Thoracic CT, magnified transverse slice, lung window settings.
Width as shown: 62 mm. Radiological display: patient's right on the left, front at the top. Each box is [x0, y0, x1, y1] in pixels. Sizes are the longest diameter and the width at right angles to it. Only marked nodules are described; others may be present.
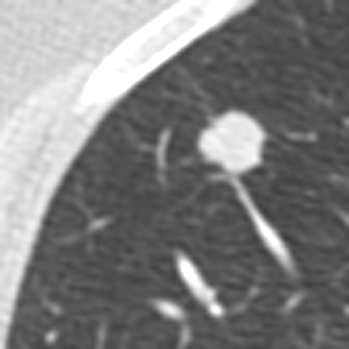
A solid nodule is seen in the lung; it measures about 1.2 x 1.1 cm on this slice. It is dense throughout, with no ground-glass part. Its bounding box is [199, 112, 265, 173].